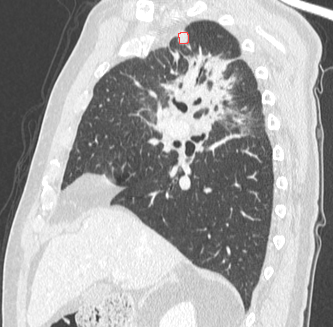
Chest CT with intravenous contrast, sagittal reconstruction, lung window settings.
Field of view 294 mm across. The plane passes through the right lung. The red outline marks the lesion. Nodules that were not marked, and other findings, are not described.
Solid nodule in the right upper lobe, about 9 mm. It is of uniform soft-tissue density and hides the vessels within it.